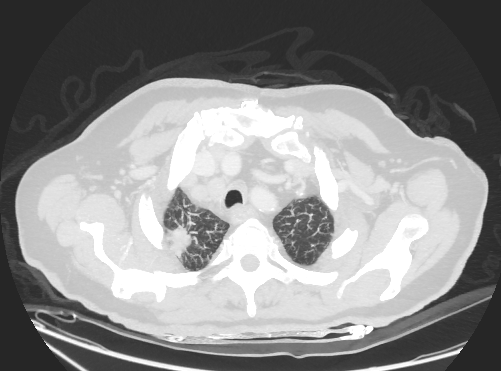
Chest CT, 9 mm axial MIP, lung window.
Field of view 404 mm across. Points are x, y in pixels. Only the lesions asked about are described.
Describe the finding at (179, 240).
Solid lung nodule in the apical zone of the right lung, about 3.2 x 2.5 cm.